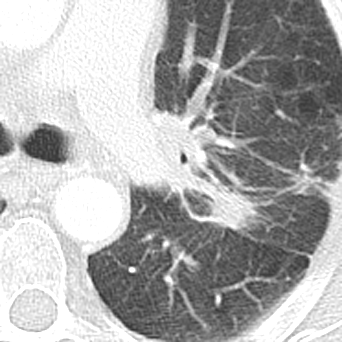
Thoracic CT, targeted transverse slice, lung window.
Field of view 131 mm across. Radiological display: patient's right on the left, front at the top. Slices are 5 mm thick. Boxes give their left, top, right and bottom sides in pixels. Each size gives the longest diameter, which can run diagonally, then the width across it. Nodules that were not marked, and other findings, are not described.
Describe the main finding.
Solid mass in the lung, about 2.6 x 1.4 cm.
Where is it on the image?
Position: left=195, top=181, right=258, bottom=229.